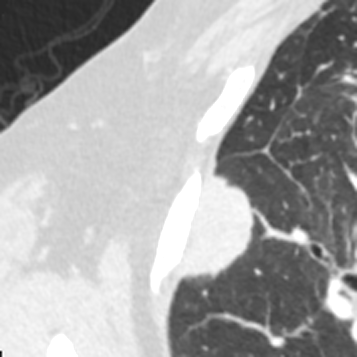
CT of the chest, magnified axial slice, lung window.
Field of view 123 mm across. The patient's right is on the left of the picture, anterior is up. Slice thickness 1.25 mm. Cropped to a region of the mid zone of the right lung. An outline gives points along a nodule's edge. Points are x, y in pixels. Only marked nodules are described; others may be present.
On this image: A solid mass is seen in the right mid lung, against the costal pleura; it measures about 45 by 22 mm on this slice. Outline: 213,155 208,164 204,197 190,243 176,276 178,281 195,277 216,278 247,251 253,237 253,212 247,194 239,186 226,183 225,176 215,172.
Impression: Solid mass in the right mid lung, 45 mm.